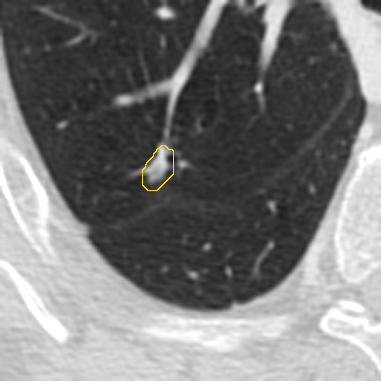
Chest CT, enlarged transverse slice, lung window settings.
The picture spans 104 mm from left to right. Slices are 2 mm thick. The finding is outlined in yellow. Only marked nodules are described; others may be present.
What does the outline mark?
Solid nodule in the lung, about 12 by 7 mm.